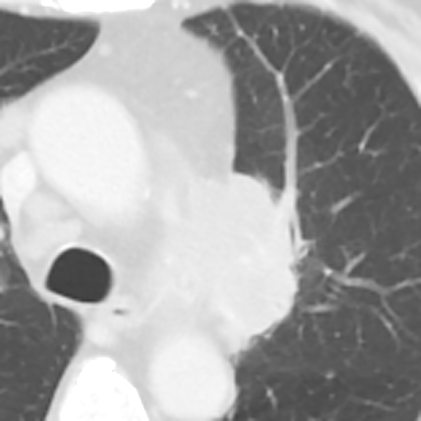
Thoracic CT, axial image, magnified, lung window.
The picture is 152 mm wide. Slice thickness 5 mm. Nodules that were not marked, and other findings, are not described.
- Findings: This slice shows a solid mass of about 65 by 39 mm in the lung.